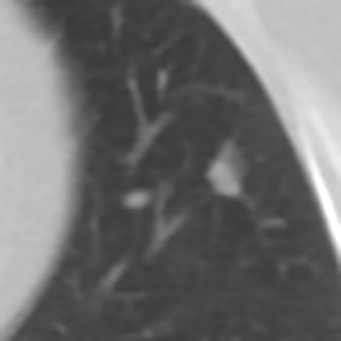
CT of the chest, transverse slice, magnified, lung window.
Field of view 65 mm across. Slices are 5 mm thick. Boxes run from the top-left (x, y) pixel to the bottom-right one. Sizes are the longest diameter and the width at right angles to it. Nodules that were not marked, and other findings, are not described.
This slice shows a nodule of about 9 by 6 mm in the lung. Location on the image: (211, 162) to (245, 198).